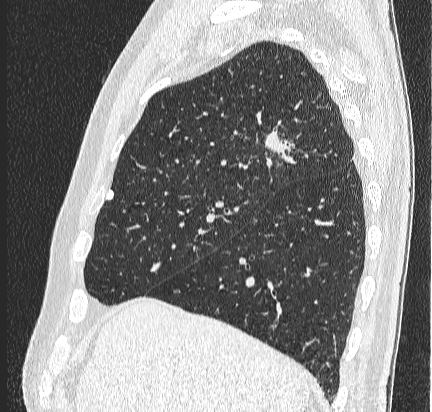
CT of the chest, sagittal reformatted image, lung window (level -550, width 1400 HU).
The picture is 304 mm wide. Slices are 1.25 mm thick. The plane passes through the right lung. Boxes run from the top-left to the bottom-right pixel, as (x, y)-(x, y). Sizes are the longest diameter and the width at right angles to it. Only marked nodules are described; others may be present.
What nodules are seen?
There are two pulmonary nodules on this plane. (1) 7 x 5 mm calcified lung nodule in the right mid zone, anterior, within (106, 190)-(114, 200). (2) 19 x 15 mm solid mass in the right upper lung, within (266, 131)-(290, 153).